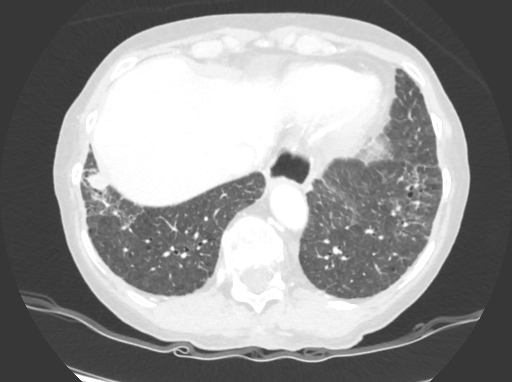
Chest CT, axial slice, lung window settings.
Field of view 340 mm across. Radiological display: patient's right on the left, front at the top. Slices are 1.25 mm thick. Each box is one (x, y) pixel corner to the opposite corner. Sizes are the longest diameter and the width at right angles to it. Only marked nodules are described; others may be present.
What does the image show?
This slice shows an oval solid lung nodule of about 1.6 x 1.1 cm in the right basal zone.
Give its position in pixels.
Its bounding box is (87, 173) to (109, 191).